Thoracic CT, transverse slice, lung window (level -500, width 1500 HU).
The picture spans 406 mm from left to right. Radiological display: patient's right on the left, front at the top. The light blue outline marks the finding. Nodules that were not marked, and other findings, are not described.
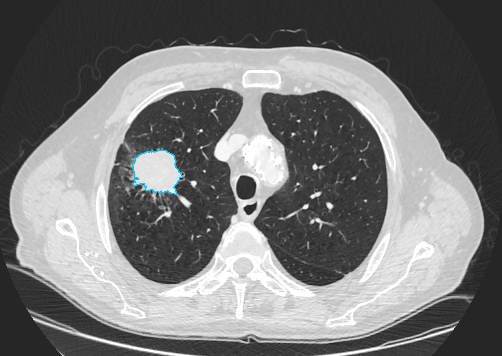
FINDINGS: There is a solid mass in the upper zone of the right lung, measuring about 43 by 38 mm.